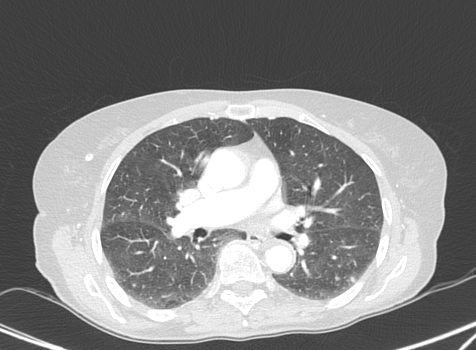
CT of the lungs, transverse slice, lung window (level -600, width 1600 HU).
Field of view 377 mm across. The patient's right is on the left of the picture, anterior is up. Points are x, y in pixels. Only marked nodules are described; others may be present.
There are three pulmonary nodules on this slice. (1) Nodule, 4 mm, in the mid zone of the right lung, posteriorly, peripheral, at (134, 285). (2) Nodule, 5 by 3 mm, in the left mid lung, posterior, close to the pleura, at (336, 278). (3) Nodule, 5 mm, in the left lung, posterior, at (353, 279).